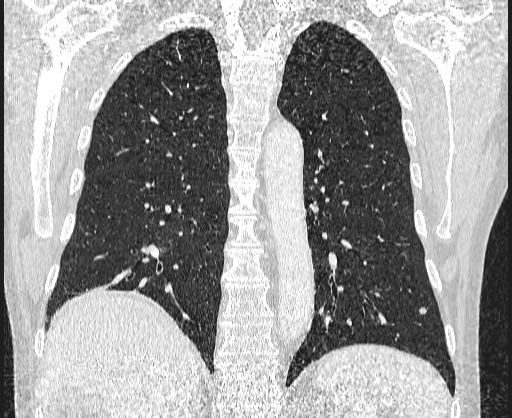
Thoracic CT, contrast-enhanced, coronal reformat, lung window (level -450, width 1500 HU).
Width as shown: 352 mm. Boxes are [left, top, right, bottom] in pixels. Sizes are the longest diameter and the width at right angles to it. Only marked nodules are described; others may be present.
FINDINGS: A solid nodule is seen in the left lower lung; it measures about 6 mm on this plane. Its bounding box is [419, 307, 427, 313].
Impression: Solid nodule in the left lower lung, 6 mm.